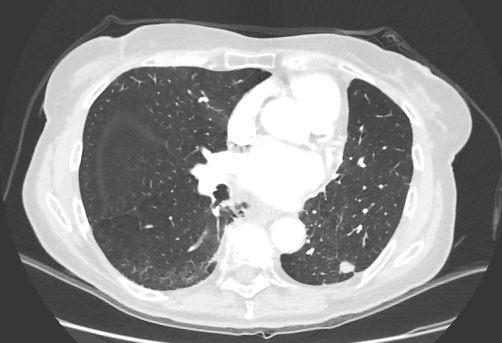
Thoracic CT with intravenous contrast, series of six axial images, cranial to caudal, lung window settings.
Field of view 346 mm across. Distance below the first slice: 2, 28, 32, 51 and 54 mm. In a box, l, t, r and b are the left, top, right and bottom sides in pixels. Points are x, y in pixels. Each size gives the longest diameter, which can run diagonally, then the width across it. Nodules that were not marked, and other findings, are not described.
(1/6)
There is a solid pulmonary nodule in the mid zone of the left lung, posteriorly, close to the pleura, measuring about 13 by 10 mm. Position: l=339, t=261, r=355, b=275.
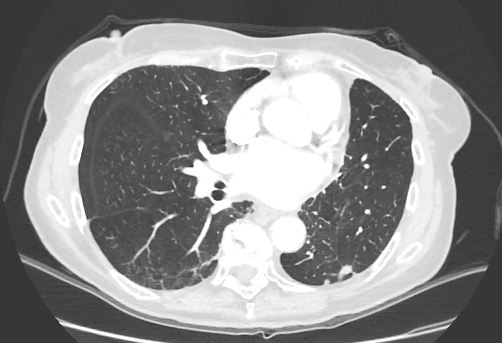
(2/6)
This slice shows at least two nodules. (1) 4 mm pulmonary nodule in the left lung, posteriorly, at (327, 281). (2) Cluster of touching nodules or irregular nodule, 15 by 10 mm, in the mid zone of the left lung, posteriorly, peripheral, within l=338, t=265, r=355, b=282.
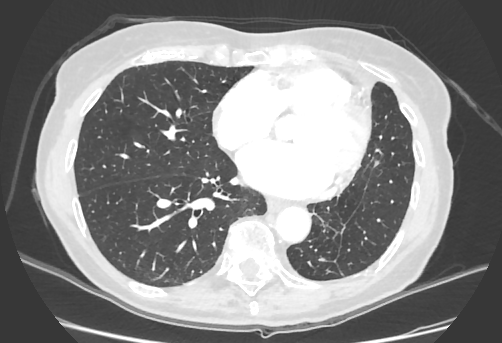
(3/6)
A pulmonary nodule is seen in the left lower lobe, posterior; it measures about 5 by 3 mm on this slice. Its bounding box is l=318, t=258, r=325, b=261.
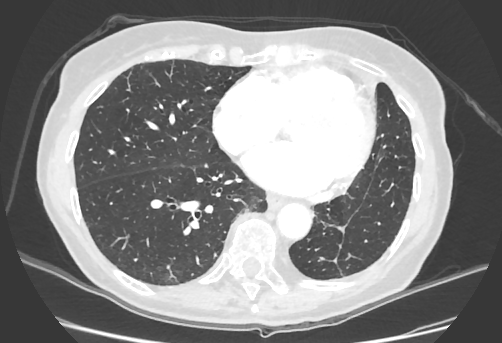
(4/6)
Pulmonary nodule in the left lower lobe, posterior, about 4 mm. It lies at (322, 259).
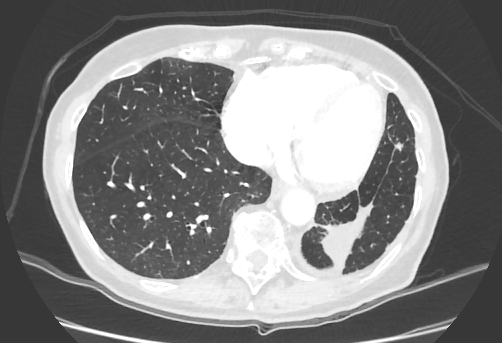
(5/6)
There is a solid pulmonary nodule in the left lower zone, peripheral, measuring about 6 mm. Position: l=395, t=142, r=403, b=151.
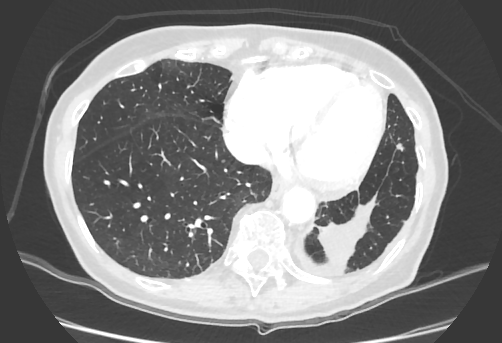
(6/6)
Solid pulmonary nodule in the left lower lung, peripheral, about 6 mm. Its bounding box is l=396, t=143, r=404, b=151.
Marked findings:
Multiple pulmonary nodules in the left lung.